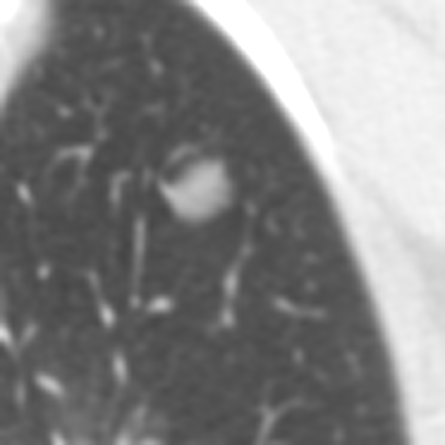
Thoracic CT, five enlarged axial slices from top to bottom, lung window settings.
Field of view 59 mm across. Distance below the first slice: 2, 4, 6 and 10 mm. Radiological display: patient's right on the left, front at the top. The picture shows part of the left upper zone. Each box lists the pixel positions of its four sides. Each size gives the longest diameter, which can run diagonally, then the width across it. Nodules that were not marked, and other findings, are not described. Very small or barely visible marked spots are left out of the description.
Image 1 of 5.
A solid lung nodule is seen in the left upper zone; it measures about 10 by 10 mm on this slice. It lies within left=163, top=153, right=233, bottom=222.
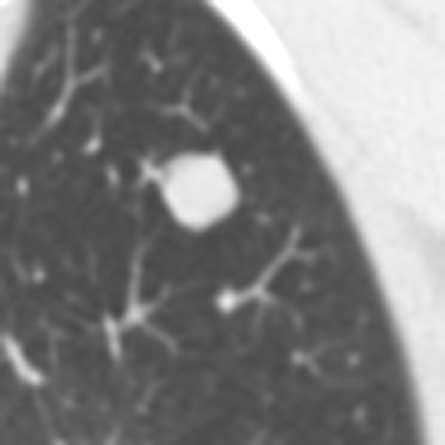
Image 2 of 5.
A rounded solid lung nodule is seen in the left upper zone; it measures about 12 by 12 mm on this slice. It lies within left=163, top=153, right=243, bottom=233.
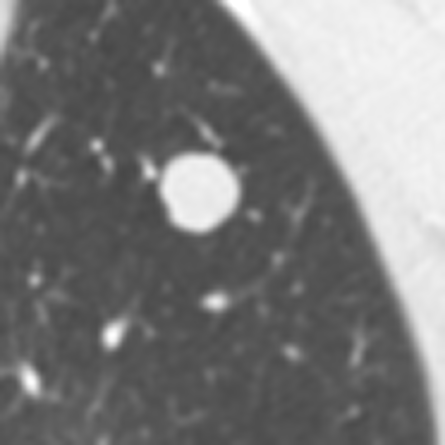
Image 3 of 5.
A solid lung nodule is seen in the left upper lung; it measures about 12 by 12 mm on this slice. Its bounding box is left=158, top=153, right=243, bottom=233.
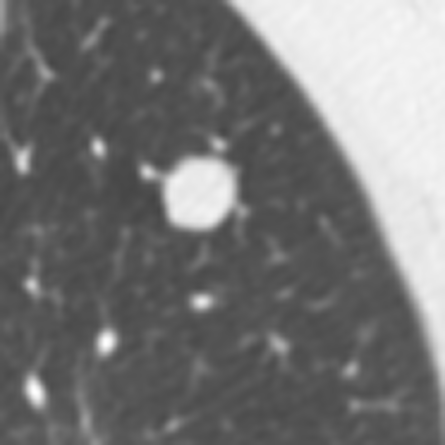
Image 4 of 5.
A round solid lung nodule is seen in the left upper lung; it measures about 12 by 11 mm on this slice. It lies within left=163, top=158, right=238, bottom=233.
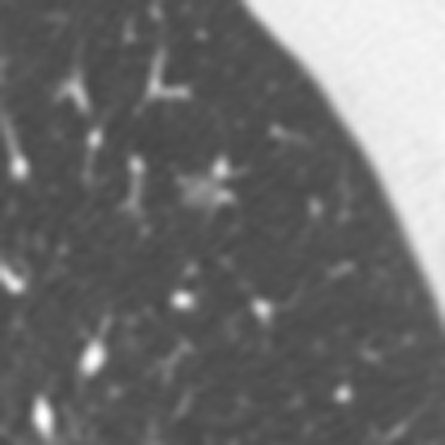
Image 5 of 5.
This slice shows a solid lung nodule of about 5 mm in the left upper lung. This slice passes near its lower edge. Location on the image: left=182, top=177, right=219, bottom=209.
Conclusion: Solid lung nodule in the upper zone of the left lung. It measures 12 by 12 mm on its widest slice and 11 mm from top to bottom, volume about 810 mm³.